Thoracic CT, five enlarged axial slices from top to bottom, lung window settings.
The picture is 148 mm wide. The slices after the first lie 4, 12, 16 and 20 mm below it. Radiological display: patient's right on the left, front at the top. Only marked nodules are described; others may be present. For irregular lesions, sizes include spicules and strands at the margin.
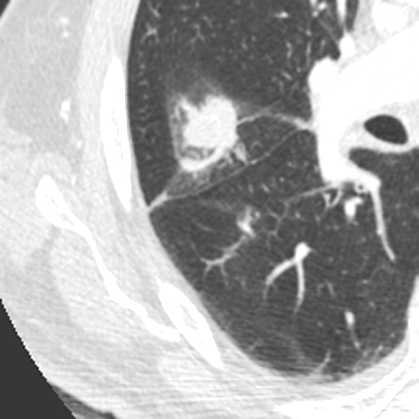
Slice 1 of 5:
A solid mass is seen in the lung; it measures about 20 x 19 mm on this slice. It is larger on the slices below.
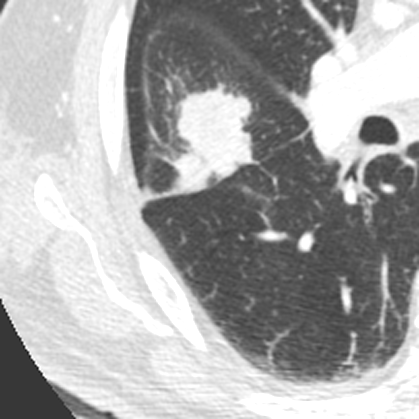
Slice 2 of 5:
The mass measures about 39 x 31 mm here. It is dense throughout, with no ground-glass part.
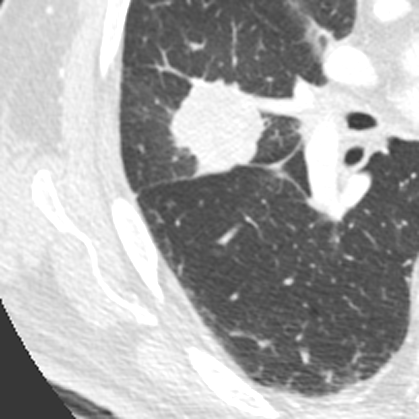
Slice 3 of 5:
It measures about 35 x 32 mm on this slice.
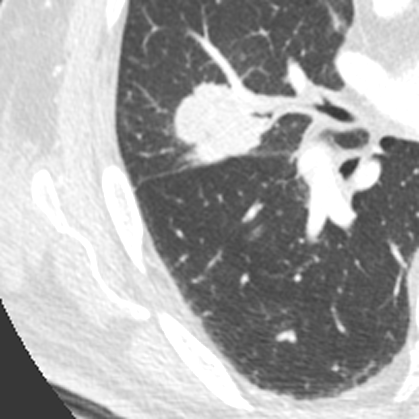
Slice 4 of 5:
About 32 x 28 mm here.
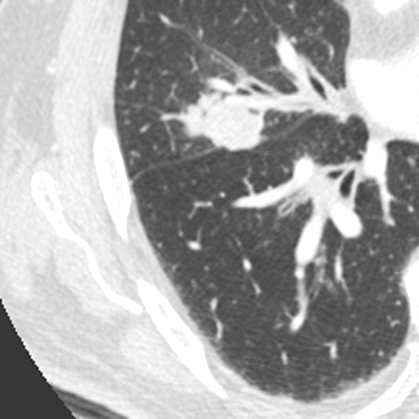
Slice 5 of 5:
About 29 x 18 mm here. It is larger on the slices above.
Summary: Solid mass in the lung, up to 39 mm on these images. A lung mass over 3 cm is treated as cancer until proven otherwise and usually needs PET/CT and tissue sampling.